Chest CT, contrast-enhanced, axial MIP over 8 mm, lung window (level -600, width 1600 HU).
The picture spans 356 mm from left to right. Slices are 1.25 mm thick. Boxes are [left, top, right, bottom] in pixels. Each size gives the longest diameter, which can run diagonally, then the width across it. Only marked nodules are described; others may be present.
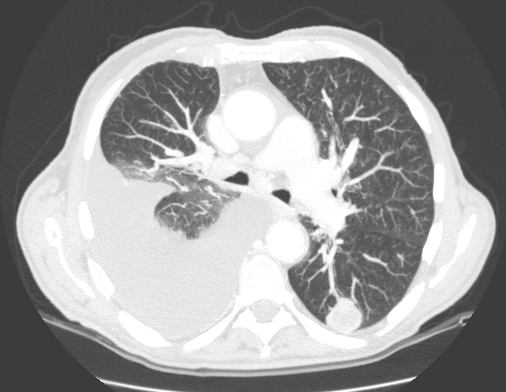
- Findings: This projection shows a solid mass of about 28 x 27 mm in the left lung, posterior.
- Position: [325, 296, 363, 335].